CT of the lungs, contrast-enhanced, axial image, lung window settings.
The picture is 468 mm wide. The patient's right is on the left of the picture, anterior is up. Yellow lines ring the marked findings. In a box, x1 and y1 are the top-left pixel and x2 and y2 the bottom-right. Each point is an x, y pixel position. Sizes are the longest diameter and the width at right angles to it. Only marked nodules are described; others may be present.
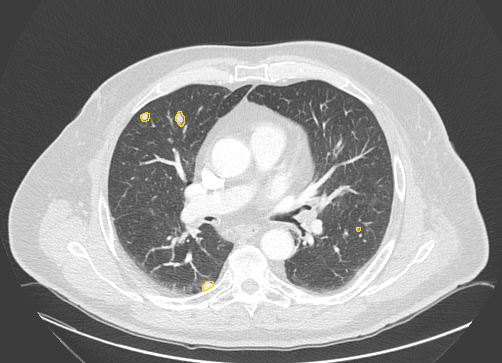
FINDINGS: This slice shows four pulmonary nodules. (1) 8 x 6 mm nodule in the mid zone of the right lung, anteriorly, peripheral, within x1=141 y1=113 x2=148 y2=120. (2) Solid nodule, 13 x 7 mm, in the right mid lung, anterior, away from the chest wall, within x1=176 y1=112 x2=183 y2=125. (3) Solid nodule, 11 x 5 mm, in the right mid zone, posteriorly, within x1=203 y1=282 x2=212 y2=290. (4) Nodule, 3 mm, in the left mid lung, at (358, 229).
Conclusion: Four pulmonary nodules in both lungs, the largest 13 mm on this slice.